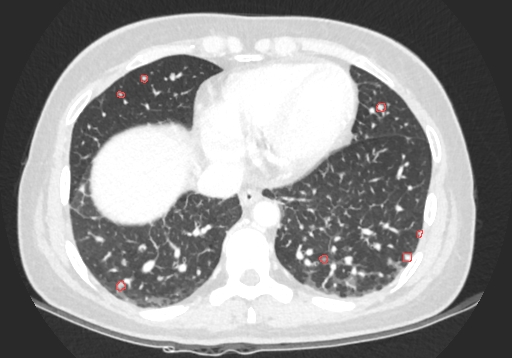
Chest CT, axial image, lung window.
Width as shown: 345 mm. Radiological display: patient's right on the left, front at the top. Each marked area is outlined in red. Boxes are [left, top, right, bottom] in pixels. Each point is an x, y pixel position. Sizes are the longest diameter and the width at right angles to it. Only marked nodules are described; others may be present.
Description: Seven nodules are seen on this slice. (1) 4 mm nodule in the basal zone of the right lung, anterior, subpleural, at (119, 94). (2) 5 mm nodule in the right basal lung, posteriorly, peripheral, within [117, 282, 124, 289]. (3) 4 mm nodule in the basal zone of the right lung, anteriorly, peripheral, at (144, 78). (4) 4 mm nodule in the left basal zone, posterior, away from the chest wall, within [320, 256, 326, 261]. (5) Nodule, 6 mm, in the basal zone of the left lung, anteriorly, within [377, 104, 384, 110]. (6) 6 mm nodule in the left basal zone, posteriorly, abutting the pleura, within [404, 254, 410, 260]. (7) Nodule, 4 x 2 mm, in the left basal zone, posterior, abutting the pleura, at (419, 233).
Impression: Seven pulmonary nodules in both lungs, the largest 6 mm on this slice.